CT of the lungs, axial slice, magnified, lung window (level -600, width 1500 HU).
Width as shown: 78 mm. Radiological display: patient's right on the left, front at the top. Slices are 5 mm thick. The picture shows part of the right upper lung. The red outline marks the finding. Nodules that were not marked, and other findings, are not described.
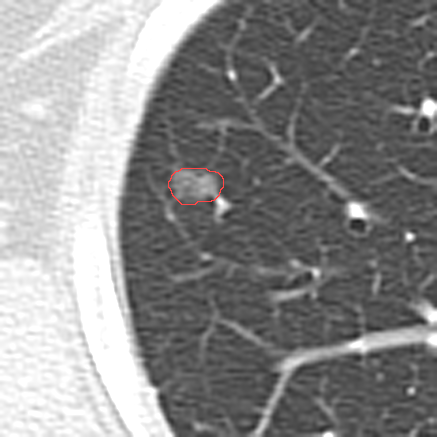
FINDINGS: A nodule is seen in the right upper lung, subpleural; it measures about 9 by 6 mm on this slice.